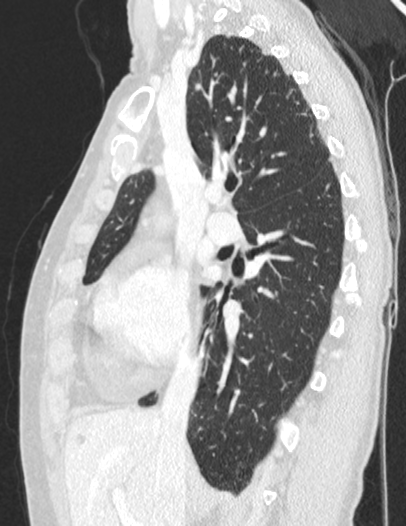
CT of the chest, contrast-enhanced, sagittal reconstruction, lung window.
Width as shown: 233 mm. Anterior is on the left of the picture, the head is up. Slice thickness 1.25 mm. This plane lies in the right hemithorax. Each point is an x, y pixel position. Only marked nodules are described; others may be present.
- Findings: Nodule in the right upper lobe, anteriorly, about 0.4 x 0.3 cm.
- Position: (198, 86).
- Impression: Nodule in the right upper lobe, 0.4 cm.